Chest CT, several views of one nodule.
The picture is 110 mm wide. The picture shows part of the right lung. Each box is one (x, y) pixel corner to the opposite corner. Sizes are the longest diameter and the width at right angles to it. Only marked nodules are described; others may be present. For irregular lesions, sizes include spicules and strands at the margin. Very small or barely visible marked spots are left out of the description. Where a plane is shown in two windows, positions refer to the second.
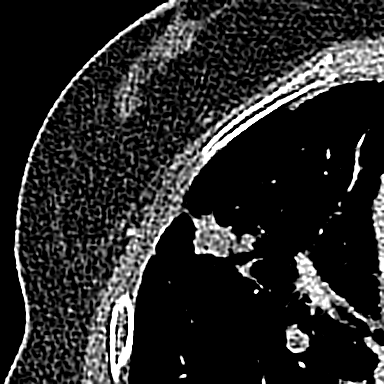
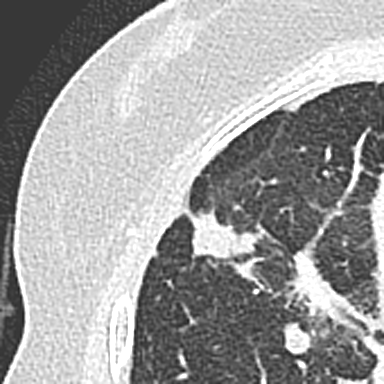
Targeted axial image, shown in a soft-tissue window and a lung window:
At least three nodules are seen on this slice. (1) Cluster of touching nodules or irregular nodule, 23 by 14 mm, in the right lung, within (188, 211) to (263, 261). (2) Nodule, 10 by 7 mm, in the right lung, away from the chest wall, within (287, 323) to (308, 355). (3) 18 by 7 mm nodule in the right lung, within (296, 254) to (329, 308).
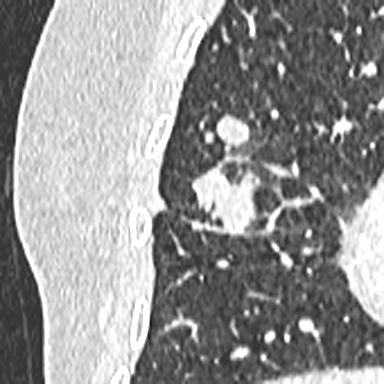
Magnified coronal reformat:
At least two nodules are seen on this plane. (1) 21 by 17 mm solid nodule in the right lung, within (193, 171) to (259, 233). (2) 10 by 8 mm nodule in the right lung, within (218, 115) to (248, 146).
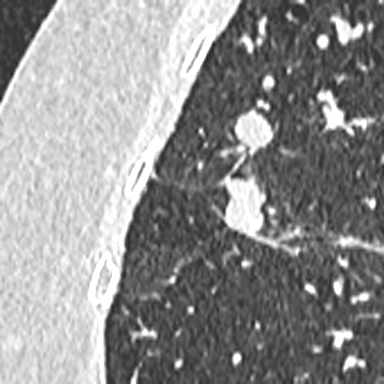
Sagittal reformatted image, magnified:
This plane shows at least three nodules. (1) Solid nodule, 18 by 14 mm, in the right lung, within (224, 175) to (267, 233). (2) 11 by 10 mm nodule in the right lung, within (235, 115) to (271, 149). (3) Solid nodule, 5 mm, in the right lung, within (263, 73) to (275, 90).
Impression: These slices show multiple nodules in the right lung.